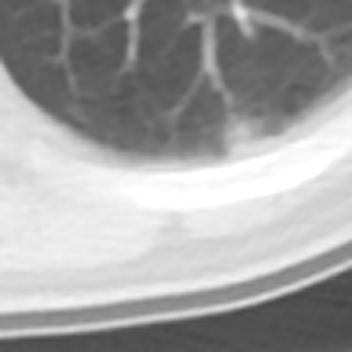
CT of the chest, enlarged transverse slice, lung window.
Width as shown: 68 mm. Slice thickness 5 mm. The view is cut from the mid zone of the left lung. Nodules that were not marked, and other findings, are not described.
- Findings: There is a round lung nodule in the left mid lung, against the costal pleura, measuring about 1.0 x 1.0 cm.
- Impression: Lung nodule in the left mid lung, 1.0 cm.